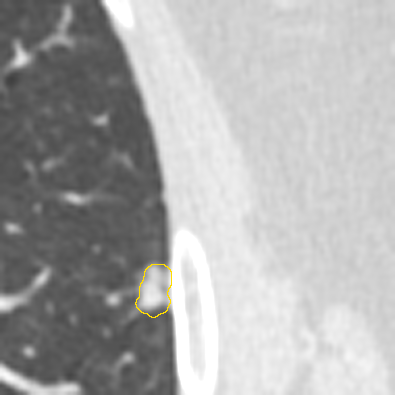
CT of the lungs, enlarged axial slice, lung window.
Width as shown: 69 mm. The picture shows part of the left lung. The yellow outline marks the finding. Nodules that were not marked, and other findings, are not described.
On this image: A solid nodule is seen in the left lung, against the costal pleura; it measures about 9 by 5 mm on this slice. It is of uniform soft-tissue density and hides the vessels within it.
Conclusion: Solid nodule in the left lung, 7 mm in average diameter.